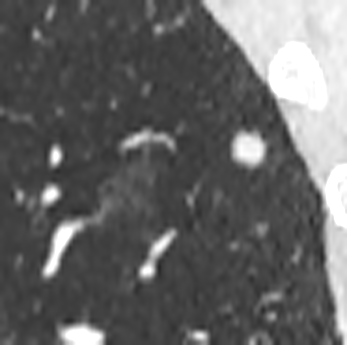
CT of the lungs, sagittal reformatted image, magnified, lung window (level -550, width 1400 HU).
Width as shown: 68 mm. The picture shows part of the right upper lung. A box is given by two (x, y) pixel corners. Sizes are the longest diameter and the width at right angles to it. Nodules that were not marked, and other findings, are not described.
This plane shows a solid lung nodule of about 8 mm in the right upper zone. Position: (232, 134)-(267, 165).